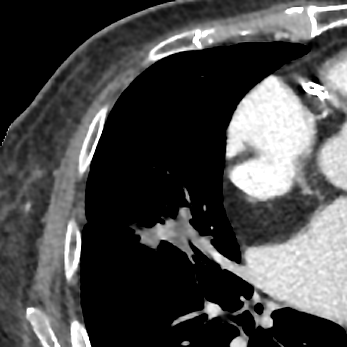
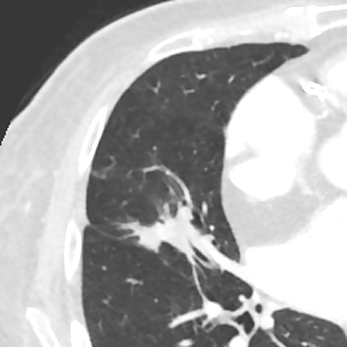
CT of the lungs, enlarged transverse slice, shown in a soft-tissue window and a lung window.
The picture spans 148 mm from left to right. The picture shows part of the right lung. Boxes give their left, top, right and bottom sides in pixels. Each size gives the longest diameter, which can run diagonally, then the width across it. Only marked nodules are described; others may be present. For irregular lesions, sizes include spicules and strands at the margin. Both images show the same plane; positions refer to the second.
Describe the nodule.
A lobulated or irregular solid lung mass is seen in the right lung, surrounded by aerated lung; it measures about 3.7 x 2.2 cm on this slice.
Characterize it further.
It is dense throughout, with no ground-glass part. It is of soft-tissue attenuation, about 50 HU.
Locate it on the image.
Position: left=133, top=207, right=214, bottom=263.